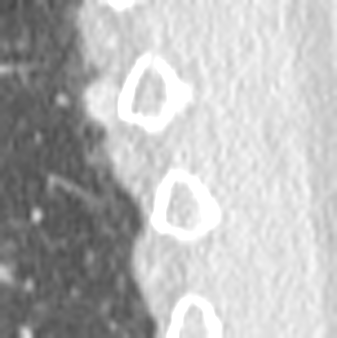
Chest CT, enlarged sagittal reformatted image, lung window settings.
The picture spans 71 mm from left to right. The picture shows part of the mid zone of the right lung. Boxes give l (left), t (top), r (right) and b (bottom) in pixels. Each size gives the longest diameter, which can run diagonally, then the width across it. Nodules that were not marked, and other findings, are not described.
Solid nodule in the right mid lung, about 9 by 7 mm. It is of uniform soft-tissue density and hides the vessels within it. It lies within l=84, t=86, r=117, b=123.